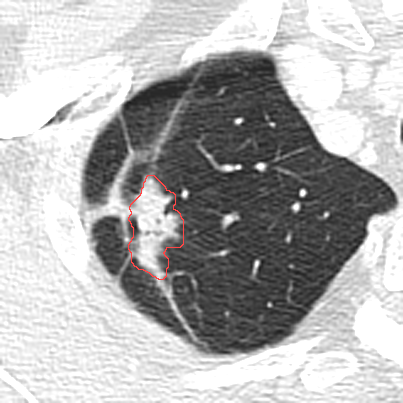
CT of the chest, magnified transverse slice, lung window.
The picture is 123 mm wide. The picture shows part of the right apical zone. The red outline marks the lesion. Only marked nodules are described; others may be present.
There is a solid lung mass in the apical zone of the right lung, measuring about 31 by 17 mm.